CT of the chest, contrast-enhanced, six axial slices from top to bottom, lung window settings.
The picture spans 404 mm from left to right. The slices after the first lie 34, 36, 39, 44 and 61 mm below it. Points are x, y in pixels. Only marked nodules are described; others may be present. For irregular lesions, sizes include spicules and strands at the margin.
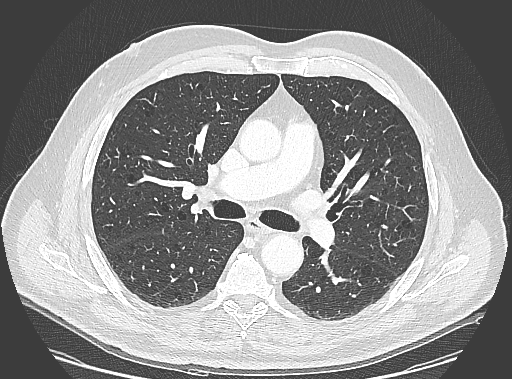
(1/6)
No nodule is recorded at this level.
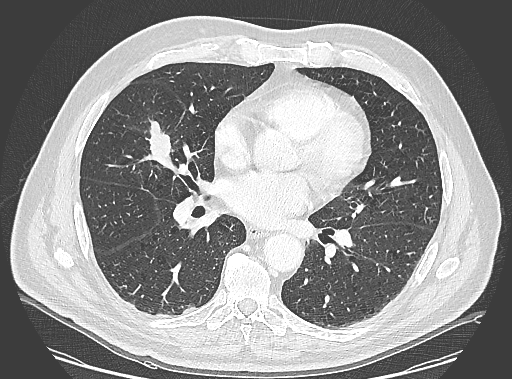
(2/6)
There is a solid mass in the right lung, measuring about 34 x 18 mm. Location on the image: (160, 143).
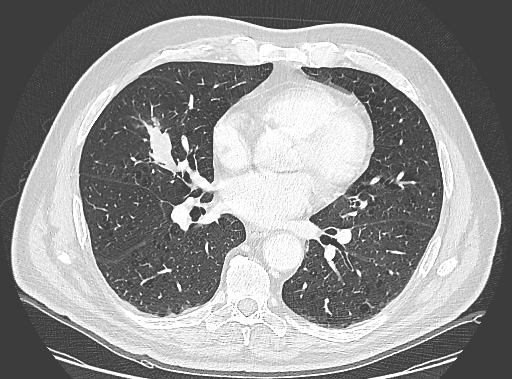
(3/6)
At this level it is about 49 x 20 mm. This is its widest level. It is of uniform soft-tissue density and hides the vessels within it. Location on the image: (161, 145).
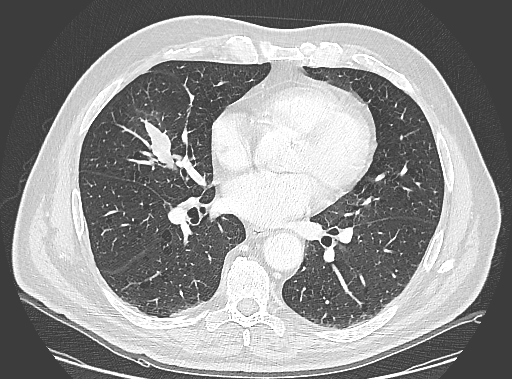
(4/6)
At this level it is about 49 x 18 mm. Position: (161, 146).
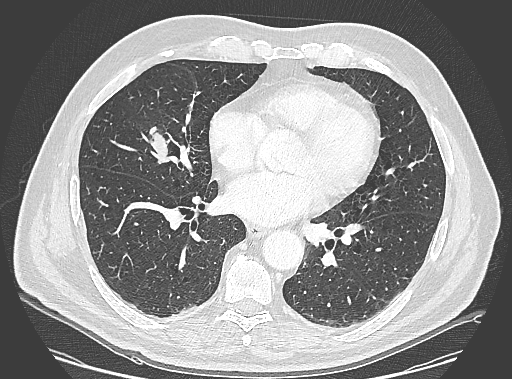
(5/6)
The mass measures about 23 x 10 mm here. It is larger on the slices above. Location on the image: (160, 143).
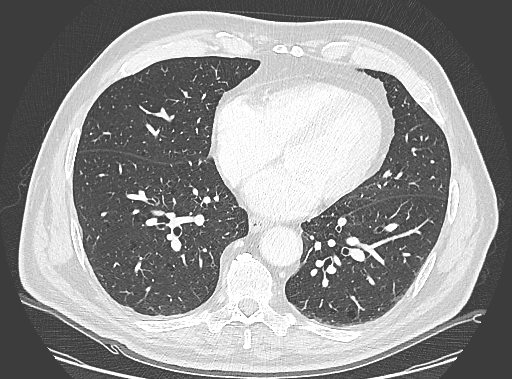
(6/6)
No marked nodule on this slice.
IMPRESSION: Solid mass in the right lung. It measures 49 x 20 mm on its widest slice and 21 mm from top to bottom, volume about 6.5 mL.